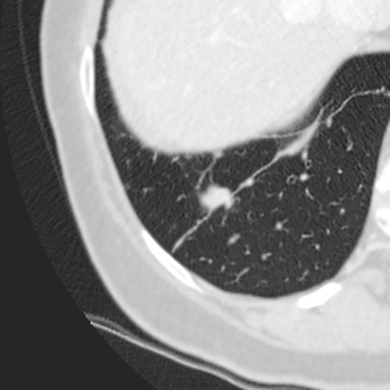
CT of the lungs, eight magnified axial slices from top to bottom, lung window settings.
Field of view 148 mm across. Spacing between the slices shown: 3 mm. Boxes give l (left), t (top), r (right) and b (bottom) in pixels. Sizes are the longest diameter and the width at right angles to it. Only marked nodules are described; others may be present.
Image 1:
Solid nodule in the lung, about 14 by 12 mm. This slice passes near its upper edge. Position: l=199, t=184, r=236, b=214.
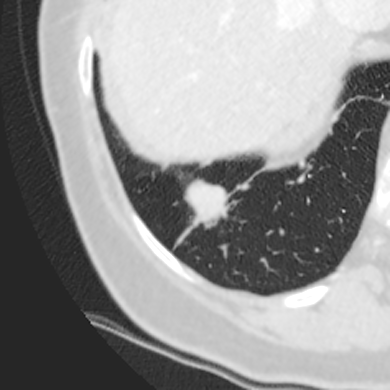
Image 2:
At this level it is about 21 by 19 mm. Its bounding box is l=183, t=178, r=231, b=231.
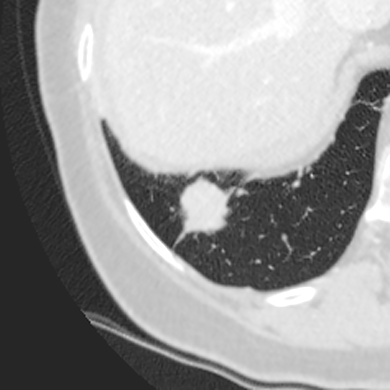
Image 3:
The nodule measures about 32 by 22 mm here. It is dense throughout, with no ground-glass part. Its bounding box is l=175, t=176, r=234, b=244.
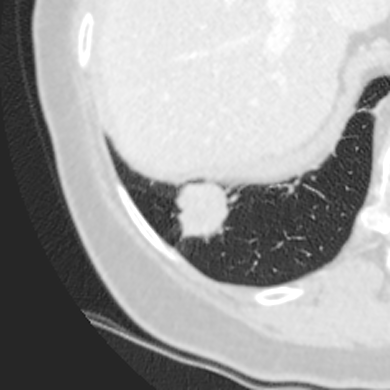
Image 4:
The nodule measures about 26 by 24 mm here. Position: l=175, t=182, r=229, b=244.
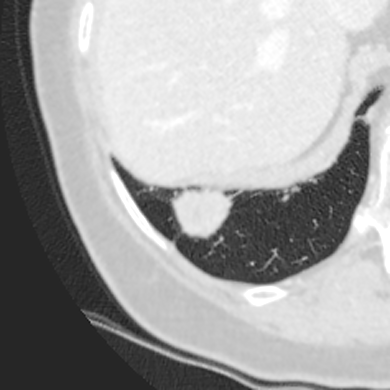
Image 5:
About 24 by 20 mm here. Location on the image: l=171, t=189, r=234, b=240.
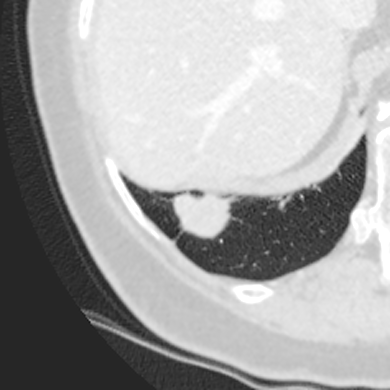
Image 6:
About 25 by 19 mm here. Location on the image: l=173, t=193, r=238, b=239.
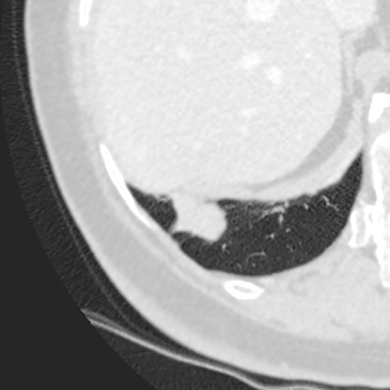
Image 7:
At this level it is about 25 by 20 mm. Position: l=171, t=194, r=228, b=246.
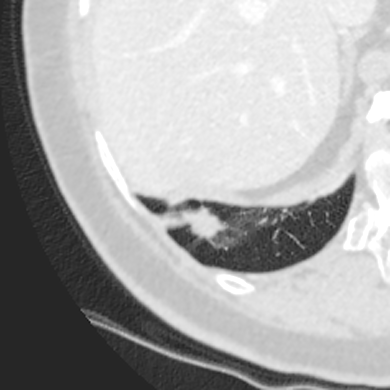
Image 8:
It measures about 27 by 13 mm on this slice. Position: l=159, t=206, r=228, b=241.
Conclusion: Solid nodule in the lung, up to 32 mm on these images.